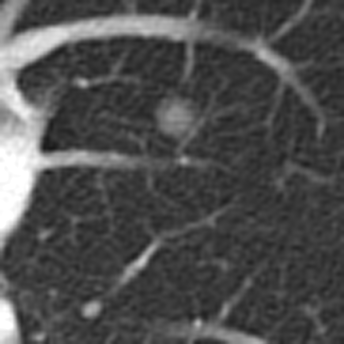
Thoracic CT, magnified axial slice, lung window settings.
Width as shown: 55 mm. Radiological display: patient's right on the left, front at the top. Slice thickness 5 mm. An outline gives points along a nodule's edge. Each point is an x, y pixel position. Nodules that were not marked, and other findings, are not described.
- Findings: There is a nodule in the lung, away from the chest wall, measuring about 8 mm.
- Position: Its edge follows (169, 98) (159, 104) (155, 122) (161, 135) (177, 143) (191, 138) (196, 114) (191, 103).